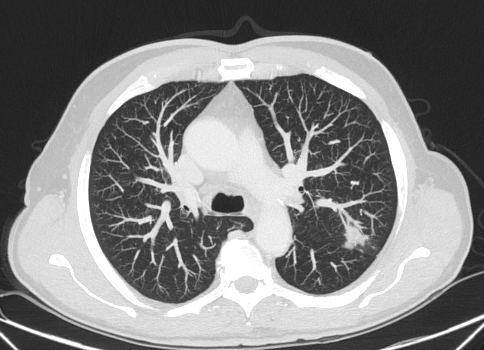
CT of the lungs, contrast-enhanced, 9 mm axial MIP, lung window.
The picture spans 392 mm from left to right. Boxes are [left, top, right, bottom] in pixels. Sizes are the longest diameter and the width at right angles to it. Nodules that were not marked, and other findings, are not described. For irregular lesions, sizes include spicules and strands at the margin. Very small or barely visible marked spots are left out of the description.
An irregular nodule or cluster of touching nodules is seen in the left lung, posterior; it measures about 2.8 x 2.4 cm on this projection. Position: [341, 223, 373, 250].